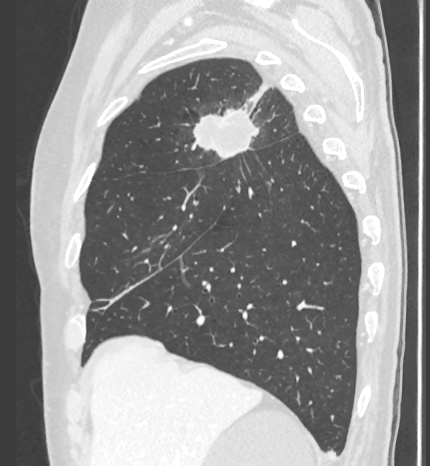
Thoracic CT, sagittal reformatted image, lung window.
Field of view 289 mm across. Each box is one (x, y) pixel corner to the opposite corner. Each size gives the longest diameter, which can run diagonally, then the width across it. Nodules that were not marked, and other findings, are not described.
FINDINGS: There is a solid mass in the upper zone, measuring about 47 by 37 mm. Position: (192, 107) to (259, 158).